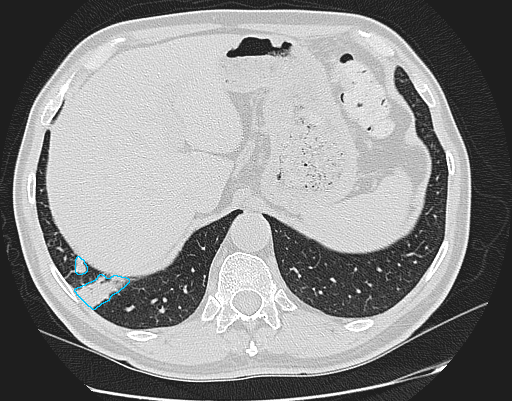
CT of the chest without contrast, transverse slice, lung window (level -450, width 1500 HU).
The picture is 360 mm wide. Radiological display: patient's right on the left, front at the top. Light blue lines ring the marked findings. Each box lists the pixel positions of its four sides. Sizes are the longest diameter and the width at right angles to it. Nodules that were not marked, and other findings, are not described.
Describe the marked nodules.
This slice shows two pulmonary lesions. (1) Solid nodule, 12 x 8 mm, in the right lower lobe, within left=76, top=257, right=86, bottom=273. (2) 38 x 22 mm solid mass in the right lower lobe, posteriorly, within left=75, top=275, right=128, bottom=308.